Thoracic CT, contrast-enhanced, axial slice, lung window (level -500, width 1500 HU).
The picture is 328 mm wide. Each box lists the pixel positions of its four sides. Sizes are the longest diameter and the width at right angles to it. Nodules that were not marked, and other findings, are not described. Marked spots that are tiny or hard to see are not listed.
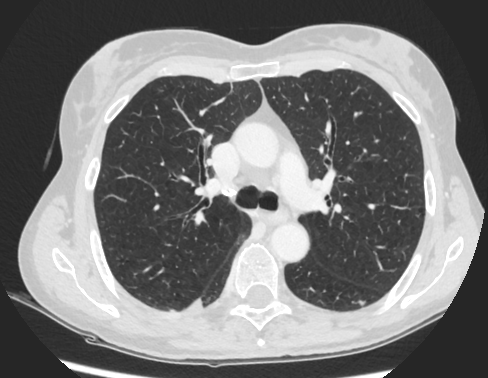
Description: Nodule in the left lung, posteriorly, about 5 mm. Position: left=359, top=300, right=366, bottom=306.
Conclusion: Left lung: nodule, mean diameter 5 mm.